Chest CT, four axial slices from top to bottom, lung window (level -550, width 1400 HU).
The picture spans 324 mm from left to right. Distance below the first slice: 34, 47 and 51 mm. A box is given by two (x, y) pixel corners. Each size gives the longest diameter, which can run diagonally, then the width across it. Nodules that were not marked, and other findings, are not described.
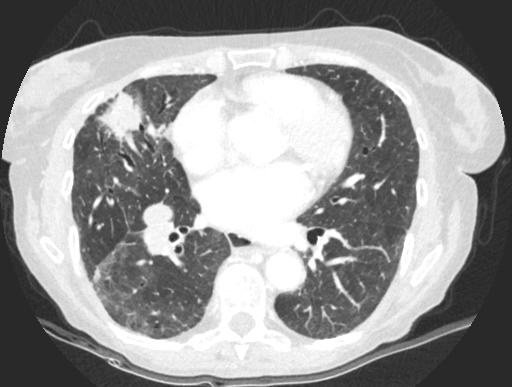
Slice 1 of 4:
This slice shows a solid mass of about 34 x 27 mm in the right lung, anterior. Location on the image: (99, 90)-(141, 142).
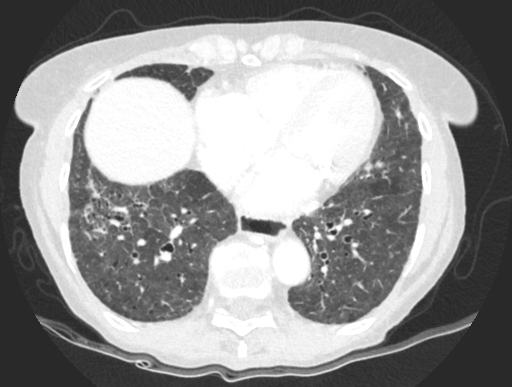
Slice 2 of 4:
No nodule is recorded at this level.
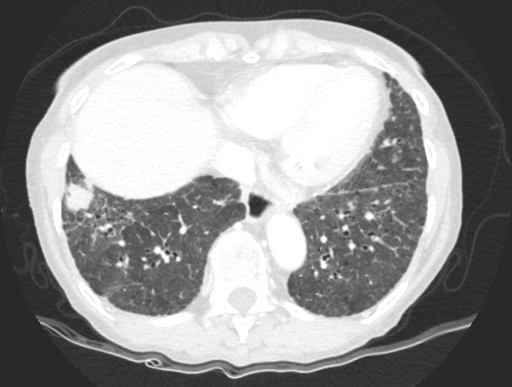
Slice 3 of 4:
Solid lesion in the right lower zone, about 24 x 18 mm. It is larger on the slices below. It lies within (67, 178)-(94, 211).
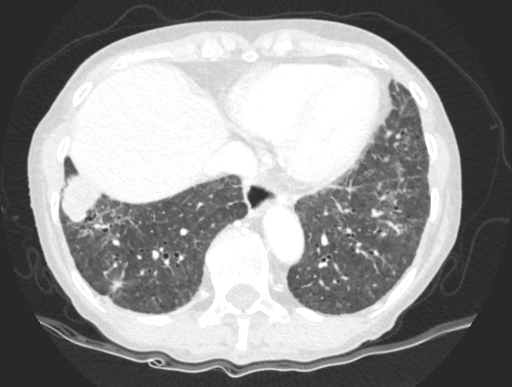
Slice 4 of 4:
This slice shows a solid lesion of about 30 x 26 mm in the right lower zone. Location on the image: (62, 175)-(104, 222).
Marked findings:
These slices show two lesions in the right lung.